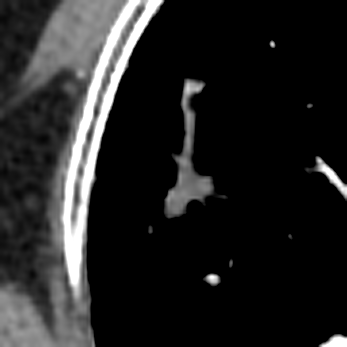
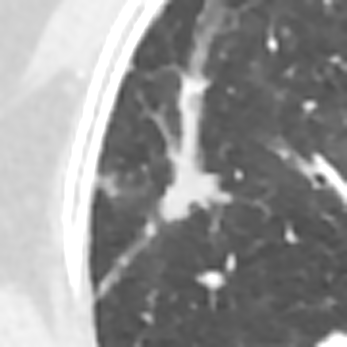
Thoracic CT, enlarged axial image, mediastinal window, then lung window.
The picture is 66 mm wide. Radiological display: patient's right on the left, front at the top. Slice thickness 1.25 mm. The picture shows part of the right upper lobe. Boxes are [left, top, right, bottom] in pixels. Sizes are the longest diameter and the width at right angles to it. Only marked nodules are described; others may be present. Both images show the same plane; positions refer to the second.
FINDINGS: This slice shows a solid lesion of about 11 by 7 mm in the right upper lobe. It is of uniform soft-tissue density and hides the vessels within it. It lies within [166, 177, 215, 219].
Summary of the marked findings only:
Right upper lobe: solid lesion, 11 mm.